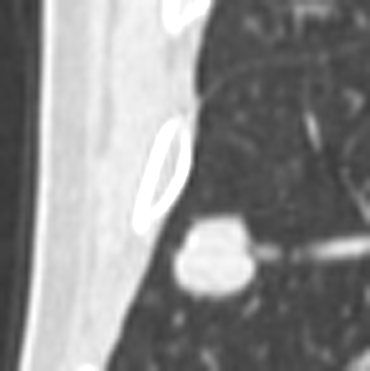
Chest CT, coronal reformat, magnified, lung window settings.
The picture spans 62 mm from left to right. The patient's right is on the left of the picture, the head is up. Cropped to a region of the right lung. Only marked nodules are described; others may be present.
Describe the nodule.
A round solid lung nodule is seen in the right lung; it measures about 1.6 x 1.4 cm on this plane.
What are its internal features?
It is dense throughout, with no ground-glass part.